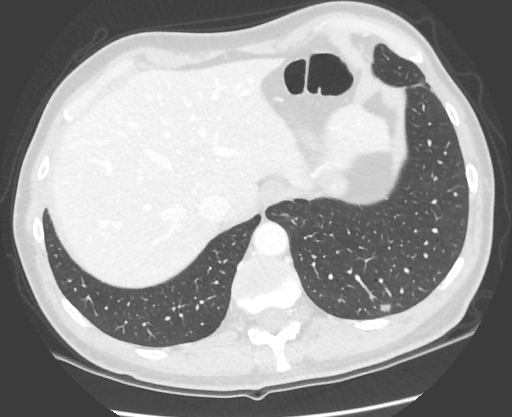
CT of the lungs, transverse slice, lung window (level -600, width 1600 HU).
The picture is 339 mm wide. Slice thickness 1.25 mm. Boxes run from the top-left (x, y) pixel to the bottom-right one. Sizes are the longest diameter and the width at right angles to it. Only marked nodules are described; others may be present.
- Findings: This slice shows a nodule of about 6 mm in the left lower lung, posteriorly. It is larger on the slices below.
- Position: Its bounding box is (380, 305) to (389, 311).